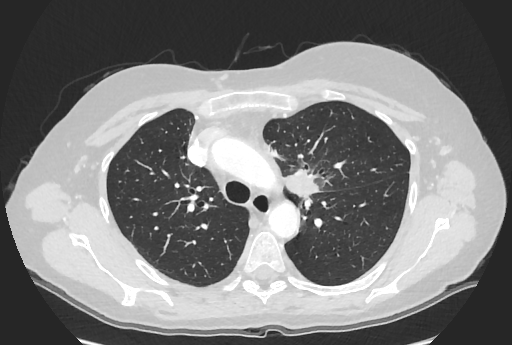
CT of the lungs, contrast-enhanced, axial slice, lung window (level -500, width 1500 HU).
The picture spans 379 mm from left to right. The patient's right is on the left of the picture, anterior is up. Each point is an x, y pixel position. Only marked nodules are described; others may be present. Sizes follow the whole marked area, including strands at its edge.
On this image: This slice shows a solid mass of about 2.8 x 1.9 cm in the left lung. Location on the image: (303, 186).